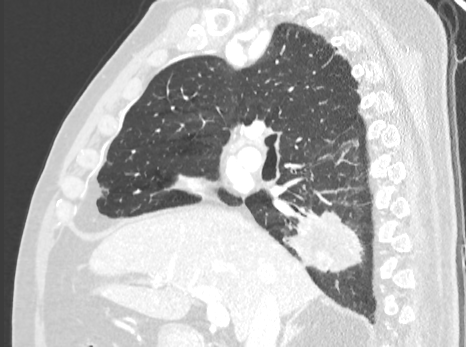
CT of the lungs with intravenous contrast, sagittal reconstruction, lung window (level -600, width 1600 HU).
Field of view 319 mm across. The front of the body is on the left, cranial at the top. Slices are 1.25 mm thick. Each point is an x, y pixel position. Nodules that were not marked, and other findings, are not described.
A solid mass is seen in the lower lobe; it measures about 5.0 x 4.0 cm on this plane. Location on the image: (325, 242).